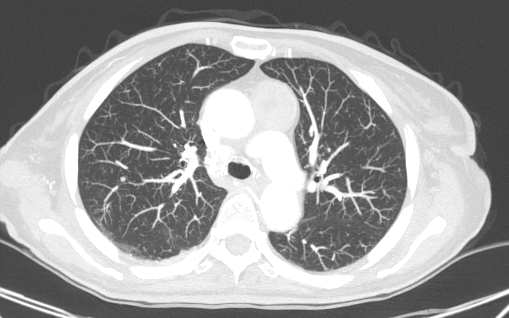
CT of the lungs, 10 mm axial MIP, lung window settings.
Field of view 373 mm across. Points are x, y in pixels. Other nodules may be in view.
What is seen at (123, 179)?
Nodule in the right upper lobe, about 6 mm.